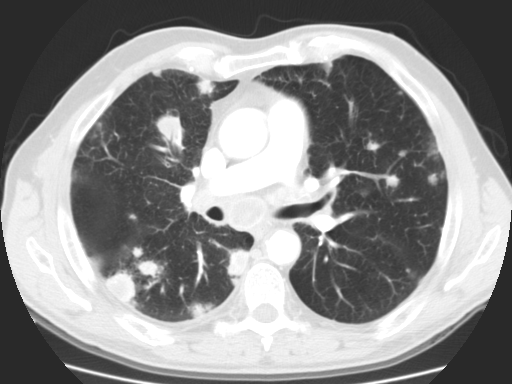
Chest CT with intravenous contrast, axial image, lung window settings.
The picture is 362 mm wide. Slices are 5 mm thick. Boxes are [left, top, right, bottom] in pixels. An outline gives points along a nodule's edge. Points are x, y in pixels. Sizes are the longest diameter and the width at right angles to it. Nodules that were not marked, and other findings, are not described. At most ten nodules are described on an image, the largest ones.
On this image: This slice shows many nodules. (1) Solid pulmonary nodule, 2.4 x 1.5 cm, in the right lung, posteriorly, within [106, 275, 135, 302]. (2) 1.6 x 1.1 cm pulmonary nodule in the mid zone of the right lung, posteriorly, outline 139,265 139,270 143,275 147,277 158,276 158,267 154,267 153,263 144,262. (3) 2.6 x 1.6 cm pulmonary nodule in the right mid lung, anterior, outline 159,117 158,127 179,146 181,146 183,142 183,127 178,116 177,117 168,114. (4) Pulmonary nodule, 1.9 x 0.9 cm, in the right mid lung, posteriorly, outline 212,306 210,303 200,302 186,309 190,314 195,315 204,312 211,308. (5) Pulmonary nodule, 1.3 x 0.9 cm, in the mid zone of the right lung, anterior, against the mediastinum or hilum, outline 196,84 197,88 203,93 208,92 214,87 214,83 211,81 202,81. (6) Pulmonary nodule, 2.6 x 1.2 cm, in the mid zone of the right lung, posteriorly, abutting the mediastinal or hilar structures, outline 241,251 233,256 230,261 229,274 238,277 232,279 233,286 247,263 248,253. (7) 1.0 x 0.7 cm pulmonary nodule in the left mid lung, anterior, within [322, 62, 332, 74]. (8) Pulmonary nodule, 0.9 x 0.7 cm, in the left mid zone, away from the chest wall, within [367, 143, 379, 151]. (9) 1.0 x 0.9 cm pulmonary nodule in the left mid lung, away from the chest wall, within [388, 175, 399, 188]. (10) Pulmonary nodule, 1.0 x 0.8 cm, in the left mid lung, subpleural, within [427, 174, 439, 185].
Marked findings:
Multiple pulmonary nodules in both lungs, up to 2.6 cm here.